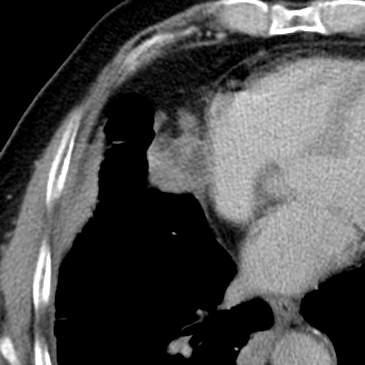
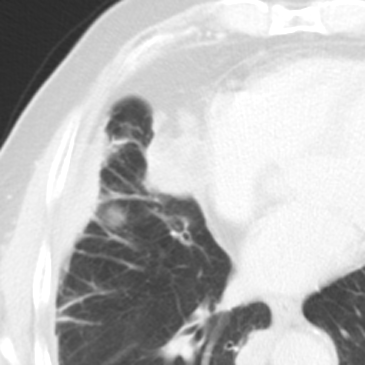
Thoracic CT, enlarged axial image, mediastinal window, then lung window.
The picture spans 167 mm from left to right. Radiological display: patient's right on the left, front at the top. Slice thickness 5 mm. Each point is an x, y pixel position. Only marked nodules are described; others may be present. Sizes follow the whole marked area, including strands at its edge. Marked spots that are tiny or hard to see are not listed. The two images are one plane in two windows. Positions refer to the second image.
This slice shows at least two lesions. (1) Elongated, band-like lesion, 89 by 21 mm, at (82, 199). (2) Lesion, 44 by 30 mm, at (173, 164).